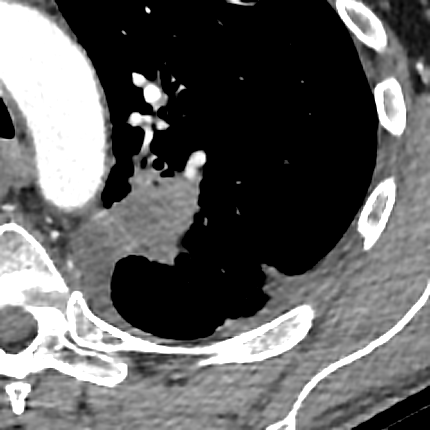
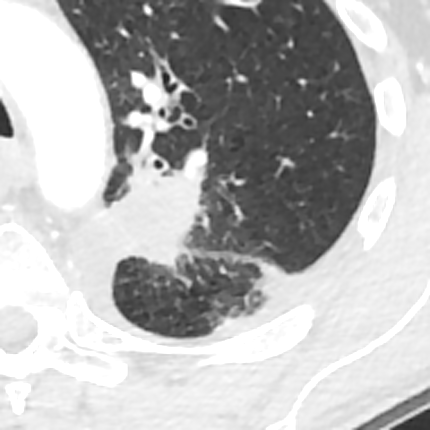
Chest CT, targeted axial image, shown in a soft-tissue window and a lung window.
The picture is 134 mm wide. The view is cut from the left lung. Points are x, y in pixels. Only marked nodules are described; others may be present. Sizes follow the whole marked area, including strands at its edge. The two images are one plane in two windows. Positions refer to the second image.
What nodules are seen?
There are two pulmonary lesions on this slice. (1) 54 x 40 mm solid mass in the left lung, at (155, 225). (2) Solid nodule, 29 x 14 mm, in the left lung, at (276, 283).